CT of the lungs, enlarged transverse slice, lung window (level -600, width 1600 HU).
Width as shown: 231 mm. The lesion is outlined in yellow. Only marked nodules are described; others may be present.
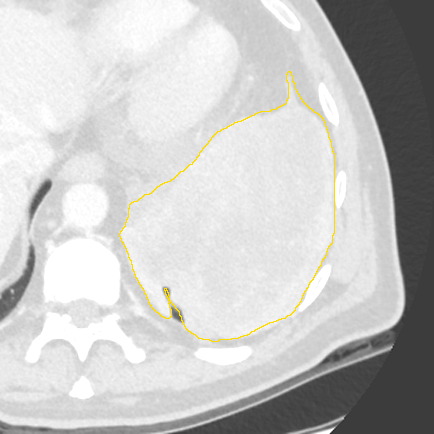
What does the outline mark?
There is a solid mass in the lung, abutting the pleura, measuring about 148 by 107 mm.